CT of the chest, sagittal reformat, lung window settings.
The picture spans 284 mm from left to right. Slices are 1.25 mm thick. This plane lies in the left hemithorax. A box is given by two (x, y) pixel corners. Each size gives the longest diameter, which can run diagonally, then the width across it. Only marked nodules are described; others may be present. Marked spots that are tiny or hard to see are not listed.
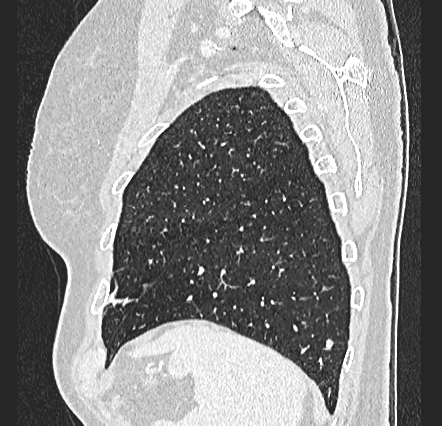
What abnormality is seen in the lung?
This plane shows a solid pulmonary nodule of about 6 mm in the left lower lobe, posteriorly.
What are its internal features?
It is of uniform soft-tissue density and hides the vessels within it.
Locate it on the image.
Location on the image: (326, 340)-(333, 347).